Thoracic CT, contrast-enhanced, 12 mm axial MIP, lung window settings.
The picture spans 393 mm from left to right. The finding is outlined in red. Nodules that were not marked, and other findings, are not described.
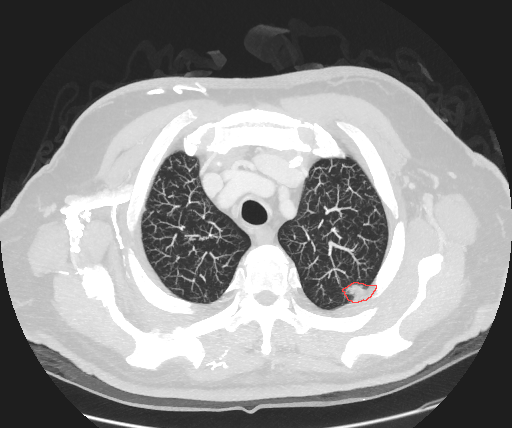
On this image: A pulmonary nodule is seen in the left upper lung, posterior; it measures about 2.5 x 1.4 cm on this projection.
Conclusion: 2.5 cm pulmonary nodule in the left upper zone.